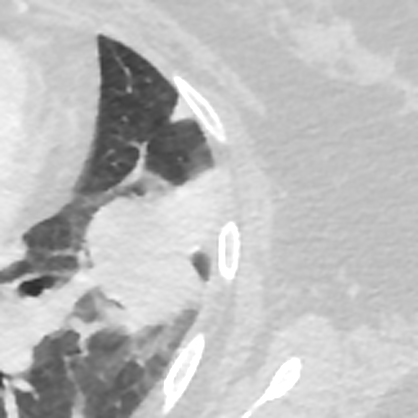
Chest CT, axial image, magnified, lung window settings.
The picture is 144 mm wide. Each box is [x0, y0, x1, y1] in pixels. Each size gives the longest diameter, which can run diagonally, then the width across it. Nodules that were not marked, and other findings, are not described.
{"findings": "Solid mass in the lung, about 66 x 46 mm.", "position": "[89, 164, 226, 329]."}